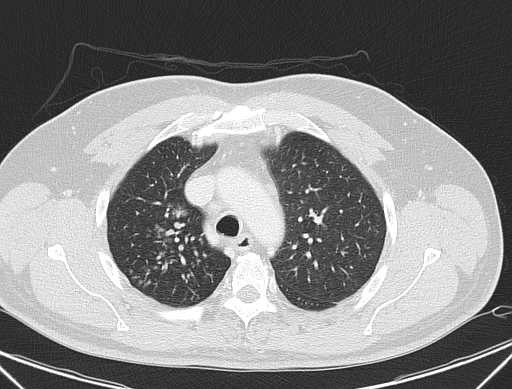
Chest CT, contrast-enhanced, whole-chest slice followed by magnified views.
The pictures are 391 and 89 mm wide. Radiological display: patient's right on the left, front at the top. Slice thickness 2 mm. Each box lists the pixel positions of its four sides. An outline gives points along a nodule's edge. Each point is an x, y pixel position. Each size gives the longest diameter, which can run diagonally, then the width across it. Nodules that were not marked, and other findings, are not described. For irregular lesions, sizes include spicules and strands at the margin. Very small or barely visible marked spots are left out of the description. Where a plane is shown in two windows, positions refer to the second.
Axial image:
At least five nodules are seen on this slice. (1) Nodule, 4 mm, in the right upper lung, posteriorly, at (131, 270). (2) 10 by 10 mm cluster of touching nodules or irregular nodule in the right upper lung, posteriorly, subpleural, within left=133, top=275, right=152, bottom=288. (3) 5 mm nodule in the right upper zone, posterior, peripheral, at (155, 268). (4) 20 by 9 mm cluster of touching nodules or irregular nodule in the right upper lobe, outline (155, 224) (155, 228) (158, 231) (158, 238) (163, 239) (163, 247) (166, 248) (165, 243) (166, 242) (171, 243) (171, 239) (162, 238) (160, 234) (164, 232) (165, 228) (163, 229). (5) 14 by 10 mm solid nodule in the right upper lobe, within left=172, top=206, right=188, bottom=219.
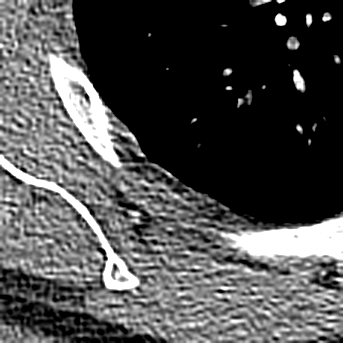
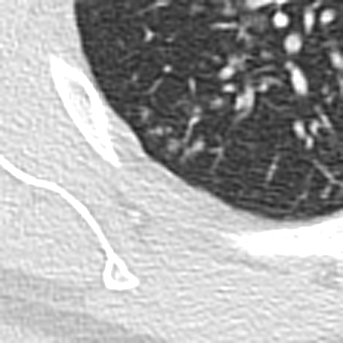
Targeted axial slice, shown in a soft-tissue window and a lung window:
This slice shows at least three nodules. (1) 5 mm nodule in the right lung, within left=142, top=106, right=153, bottom=123. (2) Irregular nodule or cluster of touching nodules, 10 by 10 mm, in the right upper lung, peripheral, within left=151, top=125, right=209, bottom=165. (3) 5 mm nodule in the right upper lung, subpleural, within left=210, top=98, right=224, bottom=111.
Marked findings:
Multiple pulmonary nodules in the right lung.